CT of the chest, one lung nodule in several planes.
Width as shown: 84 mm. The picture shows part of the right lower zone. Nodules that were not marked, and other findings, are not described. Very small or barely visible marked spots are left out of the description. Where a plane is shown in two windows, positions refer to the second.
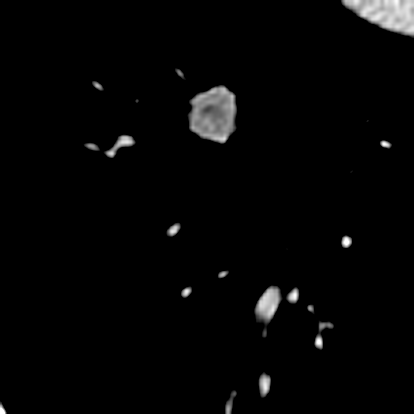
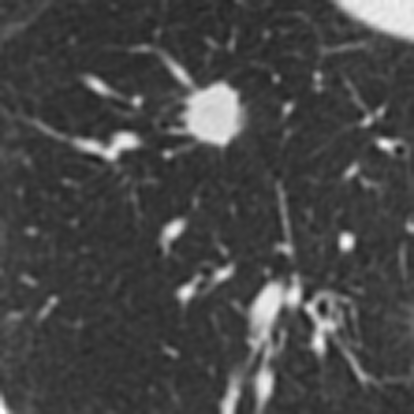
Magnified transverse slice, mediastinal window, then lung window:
This slice shows a solid lung nodule of about 1.4 x 1.3 cm in the right lower lung, surrounded by aerated lung. It is of uniform soft-tissue density and hides the vessels within it.
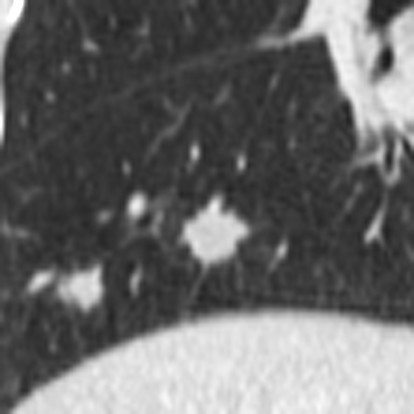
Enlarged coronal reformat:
There is a solid lung nodule in the lower zone of the right lung, measuring about 1.4 x 1.1 cm.
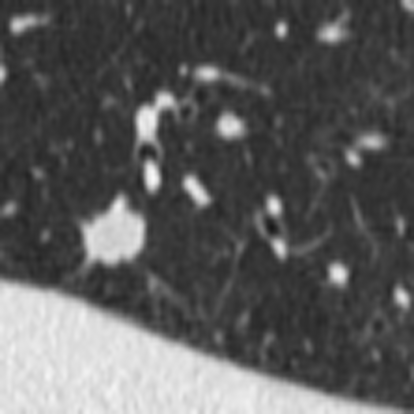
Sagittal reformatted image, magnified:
This plane shows a solid lung nodule of about 1.4 x 1.1 cm in the right lower lung.
Summary: Solid lung nodule in the right lower lung. It has a volume of about 1 mL and a craniocaudal extent of 10 mm.